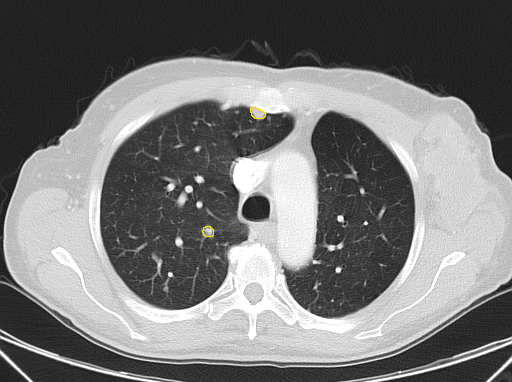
CT of the lungs, contrast-enhanced, transverse slice, lung window.
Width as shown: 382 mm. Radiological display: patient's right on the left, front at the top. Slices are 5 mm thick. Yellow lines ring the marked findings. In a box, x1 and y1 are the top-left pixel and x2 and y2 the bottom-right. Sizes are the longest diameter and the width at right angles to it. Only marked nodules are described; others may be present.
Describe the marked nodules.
There are two pulmonary nodules on this slice. (1) Nodule, 8 x 6 mm, in the right lung, surrounded by aerated lung, within x1=203 y1=227 x2=212 y2=235. (2) 11 x 6 mm nodule, anteriorly, within x1=251 y1=108 x2=264 y2=117.